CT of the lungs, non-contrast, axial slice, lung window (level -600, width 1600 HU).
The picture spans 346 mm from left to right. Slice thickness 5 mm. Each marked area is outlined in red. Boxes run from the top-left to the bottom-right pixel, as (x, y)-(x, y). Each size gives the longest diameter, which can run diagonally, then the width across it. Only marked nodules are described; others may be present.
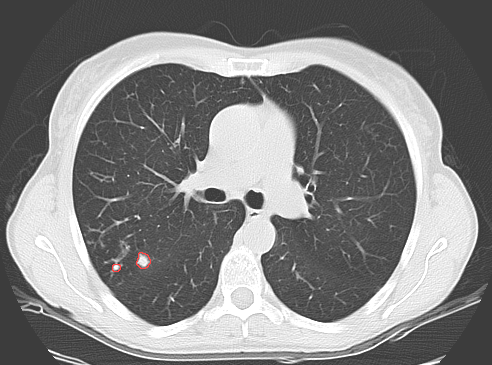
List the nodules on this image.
This slice shows two pulmonary nodules. (1) 5 mm nodule in the right mid lung, posterior, within (113, 265)-(119, 270). (2) 10 x 9 mm solid nodule in the right mid lung, posterior, away from the chest wall, within (137, 253)-(149, 267).